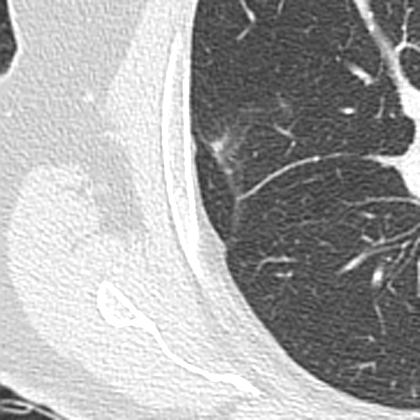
Chest CT, series of seven magnified axial images, cranial to caudal, lung window settings.
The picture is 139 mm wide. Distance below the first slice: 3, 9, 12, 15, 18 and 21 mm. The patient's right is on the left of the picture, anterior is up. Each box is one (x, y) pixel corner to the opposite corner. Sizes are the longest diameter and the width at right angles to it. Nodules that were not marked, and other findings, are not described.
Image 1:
A solid nodule is seen in the lung; it measures about 0.8 x 0.5 cm on this slice. It is larger on the slices below. Its bounding box is (211, 140) to (226, 165).
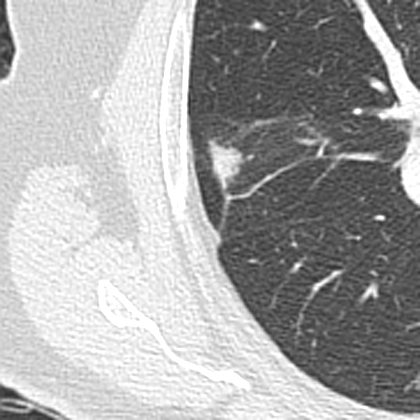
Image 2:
Solid nodule in the lung, about 1.7 x 1.1 cm. It is larger on the slices below. It lies within (209, 142) to (244, 191).
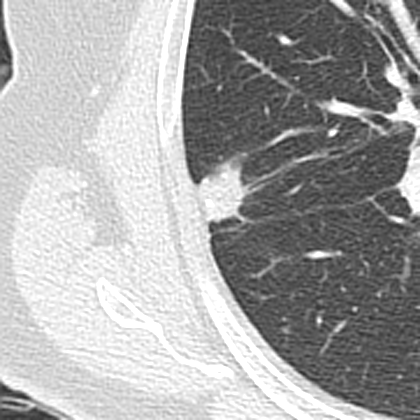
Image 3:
Solid nodule in the lung, in contact with the chest wall pleura, about 2.3 x 1.6 cm. It is dense throughout, with no ground-glass part. Its bounding box is (197, 158) to (245, 222).
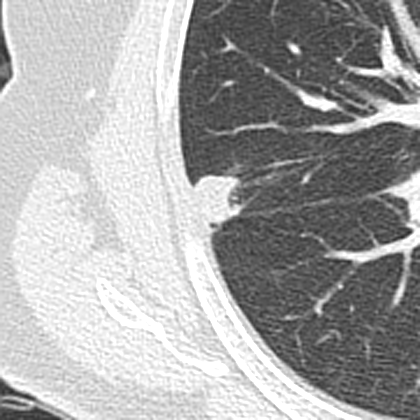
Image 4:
Solid nodule in the lung, about 1.8 x 1.7 cm. Its bounding box is (195, 176) to (244, 224).
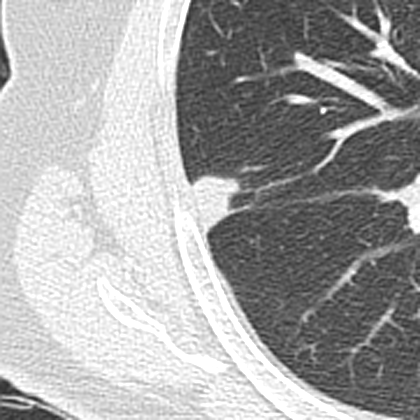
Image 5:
A solid nodule is seen in the lung; it measures about 2.1 x 1.6 cm on this slice. Location on the image: (195, 174) to (240, 235).
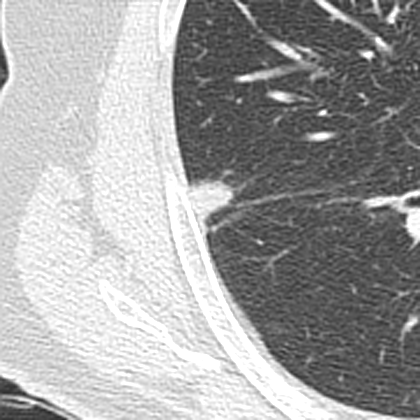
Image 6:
Solid nodule in the lung, about 1.8 x 1.4 cm. Location on the image: (190, 179) to (233, 232).
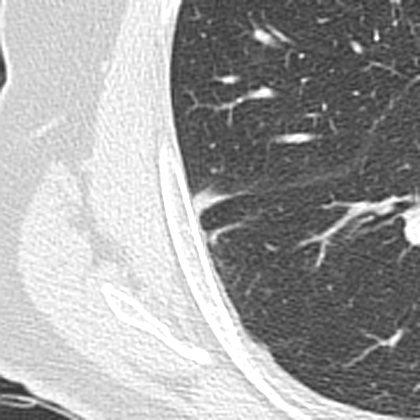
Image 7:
Solid nodule in the lung, about 1.3 x 1.0 cm. This slice passes near its lower edge. Position: (193, 186) to (232, 216).
Impression: Solid nodule in the lung, up to 2.3 cm on these images.